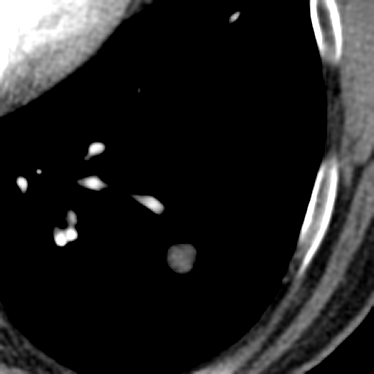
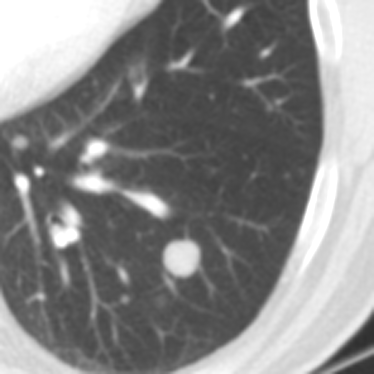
CT of the chest, enlarged transverse slice, mediastinal window, then lung window.
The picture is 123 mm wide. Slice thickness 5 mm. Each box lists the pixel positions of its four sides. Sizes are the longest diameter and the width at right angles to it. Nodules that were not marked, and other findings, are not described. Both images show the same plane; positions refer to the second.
- Findings: There are two pulmonary nodules on this slice. (1) Nodule, 6 mm, within left=13, top=134, right=29, bottom=150. (2) 15 x 12 mm nodule, surrounded by aerated lung, within left=164, top=238, right=201, bottom=277.
- Impression: Multiple pulmonary nodules, up to 15 mm here.